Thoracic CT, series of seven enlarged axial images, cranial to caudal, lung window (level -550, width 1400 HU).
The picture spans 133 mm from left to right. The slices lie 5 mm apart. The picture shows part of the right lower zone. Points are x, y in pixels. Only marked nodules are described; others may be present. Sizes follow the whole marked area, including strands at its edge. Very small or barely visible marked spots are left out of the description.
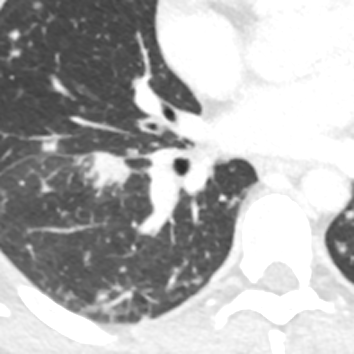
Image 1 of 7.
At least seven nodules are seen on this slice. (1) Nodule, 4 mm, in the right lung, at (15, 35). (2) 5 mm nodule in the right lung, peripheral, at (16, 54). (3) Nodule, 4 mm, in the right lung, at (37, 6). (4) Nodule, 6 mm, in the right lung, surrounded by aerated lung, at (52, 146). (5) Nodule, 6 by 4 mm, in the right lung, subpleural, at (103, 296). (6) Irregular nodule or cluster of touching nodules, 22 by 16 mm, in the right lower zone, at (107, 169). (7) 5 mm nodule, at (343, 248).
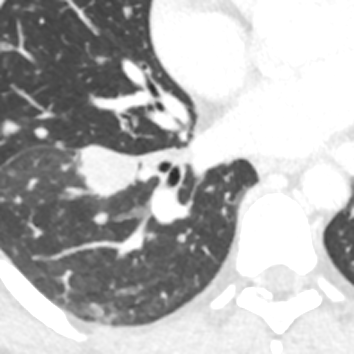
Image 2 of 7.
At least nine lesions are seen on this slice. (1) Nodule, 7 by 5 mm, in the right lung, away from the chest wall, at (10, 129). (2) Nodule, 3 mm, in the right lung, at (18, 202). (3) 6 mm nodule in the right lung, away from the chest wall, at (42, 133). (4) Nodule, 4 mm, in the right lung, at (59, 143). (5) 6 by 4 mm nodule in the right lung, surrounded by aerated lung, at (102, 219). (6) Irregular mass or group of merging nodules, 37 by 21 mm, in the right lower zone, at (106, 173). (7) 5 mm nodule in the right lung, at (128, 9). (8) 4 mm nodule in the right lung, at (210, 188). (9) 4 mm nodule in the right lung, at (227, 179).
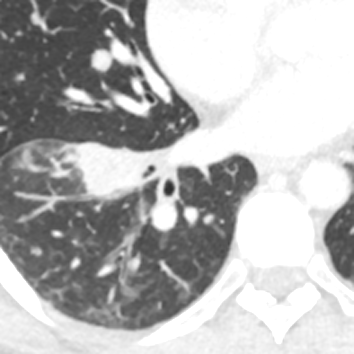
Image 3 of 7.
There are four pulmonary lesions on this slice. (1) 5 mm nodule in the right lung, close to the pleura, at (37, 250). (2) 10 by 9 mm solid nodule in the right lung, surrounded by aerated lung, at (101, 62). (3) Solid mass, 36 by 23 mm, in the lower zone of the right lung, at (106, 169). (4) 6 by 4 mm nodule in the right lung, at (209, 219).
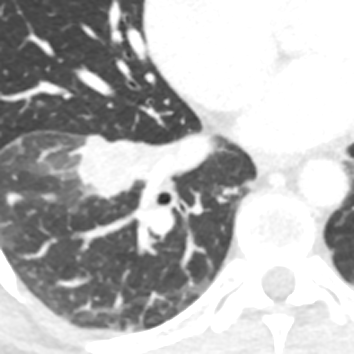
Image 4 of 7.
This slice shows three pulmonary lesions. (1) Nodule, 6 mm, in the right lung, peripheral, at (13, 199). (2) 7 by 4 mm nodule in the right lung, at (51, 199). (3) 40 by 26 mm solid mass in the right lower lung, at (112, 169).
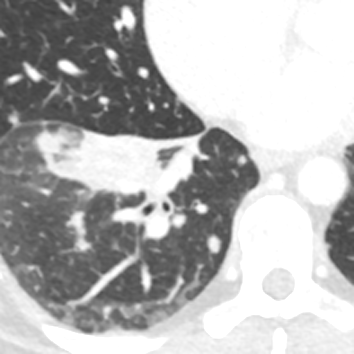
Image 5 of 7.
This slice shows at least five lesions. (1) 6 by 4 mm nodule in the right lung, away from the chest wall, at (81, 244). (2) Irregular mass or group of merging nodules, 58 by 30 mm, in the lower zone of the right lung, at (127, 165). (3) Nodule, 6 by 4 mm, in the right lung, away from the chest wall, at (180, 220). (4) 7 by 5 mm nodule in the right lung, at (214, 244). (5) 3 mm nodule in the right lung, at (242, 160).
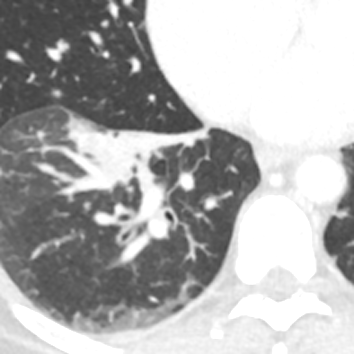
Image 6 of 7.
At least two lesions are seen on this slice. (1) Nodule, 5 mm, in the right lung, away from the chest wall, at (64, 46). (2) 61 by 40 mm group of merging nodules or irregular mass in the right lower lung, at (115, 156).
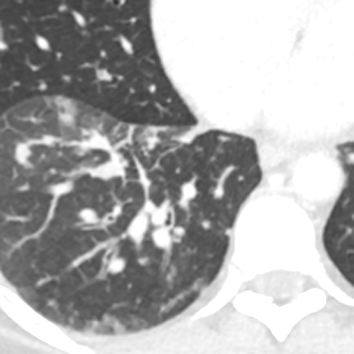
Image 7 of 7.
This slice shows at least six nodules. (1) 7 mm nodule in the right lung, surrounded by aerated lung, at (23, 153). (2) Nodule, 6 by 4 mm, in the right lung, surrounded by aerated lung, at (103, 75). (3) 22 by 14 mm cluster of touching nodules or irregular nodule in the right lower zone, at (115, 167). (4) Nodule, 5 mm, in the right lung, at (145, 262). (5) 3 mm nodule in the right lung, at (207, 226). (6) Nodule, 4 by 2 mm, in the right lung, at (229, 232).
Summary: These slices show multiple lesions in both lungs.